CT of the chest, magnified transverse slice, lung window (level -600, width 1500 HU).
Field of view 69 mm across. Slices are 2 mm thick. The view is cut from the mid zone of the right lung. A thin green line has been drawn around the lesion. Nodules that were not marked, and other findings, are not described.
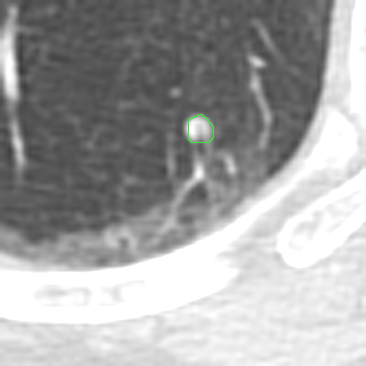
Description: A solid pulmonary nodule is seen in the right mid lung; it measures about 5 mm on this slice.